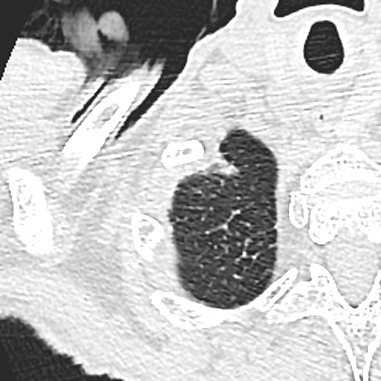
CT of the lungs, seven magnified axial slices from top to bottom, lung window.
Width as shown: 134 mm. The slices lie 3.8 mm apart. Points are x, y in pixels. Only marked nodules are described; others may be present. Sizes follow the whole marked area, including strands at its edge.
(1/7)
A cluster of touching nodules or irregular nodule is seen in the lung; it measures about 1.9 x 1.4 cm on this slice. It is larger on the slices below.
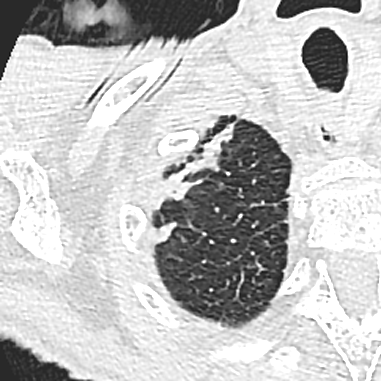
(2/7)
At least two lesions are seen on this slice. (1) Solid lesion, 1.0 x 0.6 cm, abutting the pleura, at (162, 234). (2) 4.2 x 1.3 cm elongated, band-like lesion, abutting the pleura, at (174, 189).
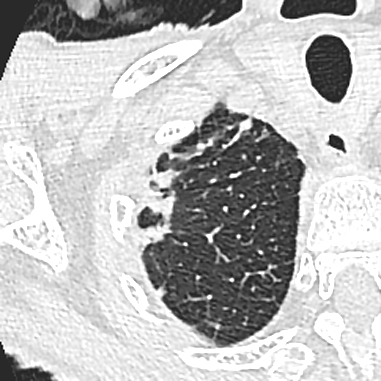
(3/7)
At least three lesions are seen on this slice. (1) Group of merging nodules or irregular mass, 3.2 x 1.3 cm, abutting the pleura, at (162, 198). (2) 0.3 x 0.3 cm nodule, abutting the pleura, at (163, 291). (3) Band-like opacity, 1.7 x 0.5 cm, abutting the pleura, at (202, 148).
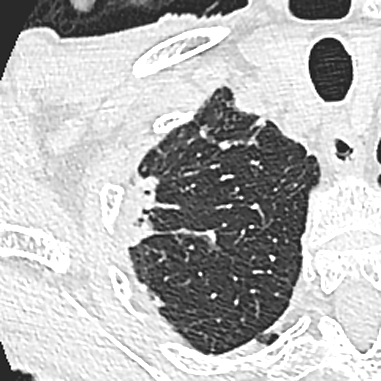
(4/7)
There is a solid lesion in the lung, measuring about 2.7 x 1.5 cm.
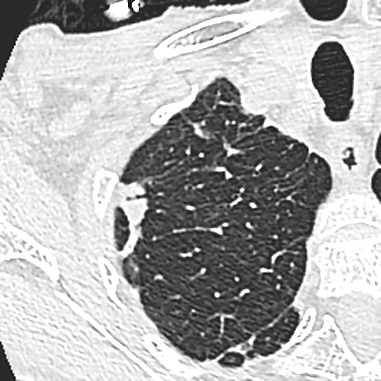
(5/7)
This slice shows an irregular nodule or cluster of touching nodules of about 2.8 x 1.3 cm in the lung.
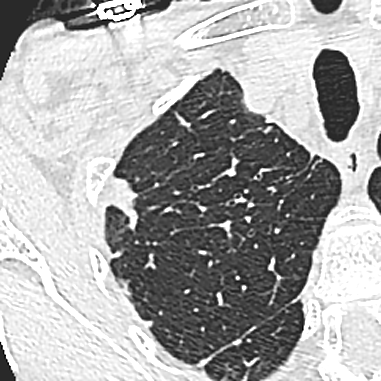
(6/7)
There is an irregular nodule or cluster of touching nodules in the lung, measuring about 2.1 x 1.2 cm. It is larger on the slices above.
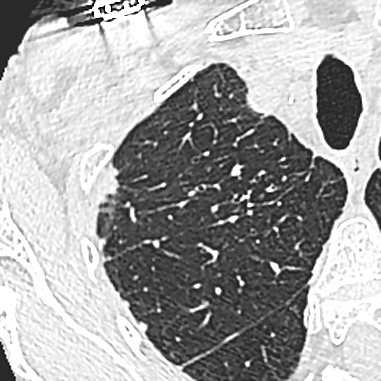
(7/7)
This slice shows a solid lesion of about 1.5 x 0.7 cm in the lung. It is larger on the slices above.
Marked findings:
Multiple pulmonary lesions.